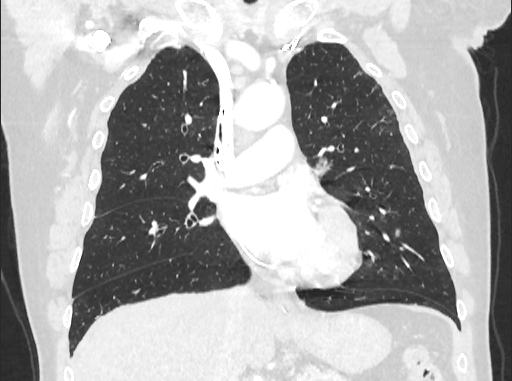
CT of the lungs, contrast-enhanced, coronal reconstruction, lung window.
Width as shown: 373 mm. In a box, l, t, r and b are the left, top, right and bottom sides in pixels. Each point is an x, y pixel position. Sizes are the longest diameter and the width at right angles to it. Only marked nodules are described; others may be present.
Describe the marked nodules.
This plane shows two pulmonary nodules. (1) 1.4 x 1.1 cm subsolid nodule in the left mid zone, within l=315, t=158, r=331, b=174. (2) Nodule, 0.5 x 0.4 cm, in the left lower lung, at (398, 231).